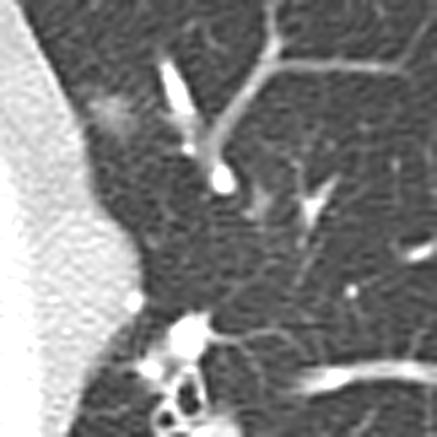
CT of the chest, magnified axial slice, lung window.
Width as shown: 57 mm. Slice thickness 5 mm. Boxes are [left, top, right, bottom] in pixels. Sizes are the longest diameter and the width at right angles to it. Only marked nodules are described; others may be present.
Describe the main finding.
This slice shows a solid nodule of about 0.6 x 0.5 cm in the lung.
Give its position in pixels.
Location on the image: [92, 97, 134, 139].